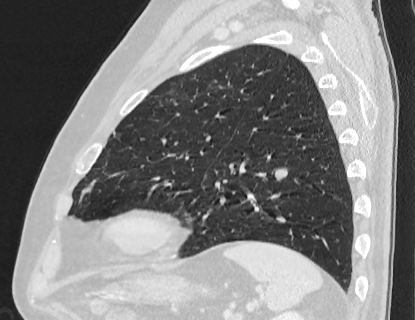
CT of the chest, contrast-enhanced, sagittal reformatted image, lung window (level -450, width 1500 HU).
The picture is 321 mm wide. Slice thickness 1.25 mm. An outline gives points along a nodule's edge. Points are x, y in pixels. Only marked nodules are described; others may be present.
Description: A round solid nodule is seen in the lung, posteriorly; it measures about 14 by 13 mm on this plane. Its outline runs through 273,168 275,172 276,180 283,180 287,177 288,168.
IMPRESSION: 14 mm solid nodule in the lung.